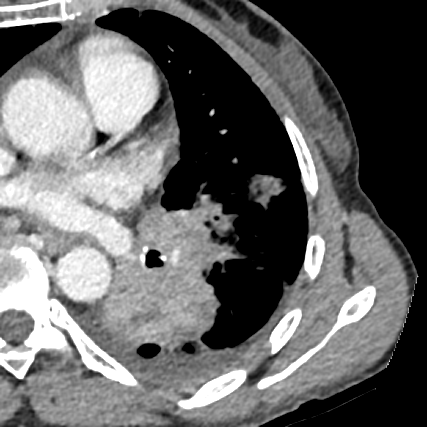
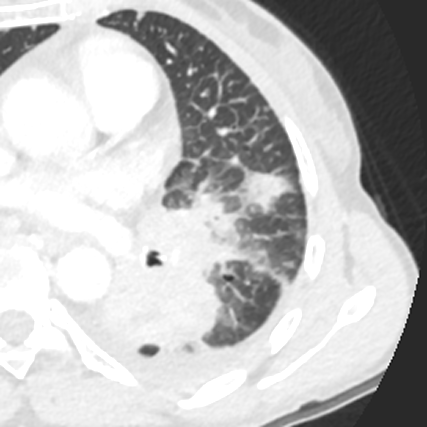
CT of the lungs, multiplanar views of a lung mass.
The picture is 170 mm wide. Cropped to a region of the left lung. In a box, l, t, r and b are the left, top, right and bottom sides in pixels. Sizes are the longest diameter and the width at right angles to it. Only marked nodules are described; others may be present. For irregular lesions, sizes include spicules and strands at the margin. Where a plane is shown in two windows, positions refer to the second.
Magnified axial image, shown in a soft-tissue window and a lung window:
There is a group of merging nodules or irregular mass in the left lung, measuring about 7.9 x 7.3 cm. It contains a lucency, either an air bronchogram or cavitation. Position: l=105, t=193, r=297, b=385.
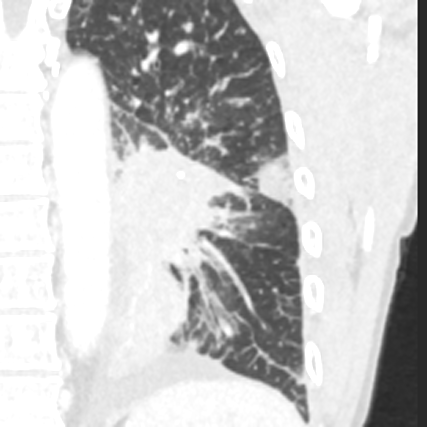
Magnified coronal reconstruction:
A solid lung mass is seen in the left lung; it measures about 8.2 x 6.3 cm on this plane. It lies within l=105, t=151, r=249, b=348.
Impression: Solid lung mass in the left lung. It measures 7.9 x 7.3 cm on its widest slice and 79 mm from top to bottom, volume about 180 mL.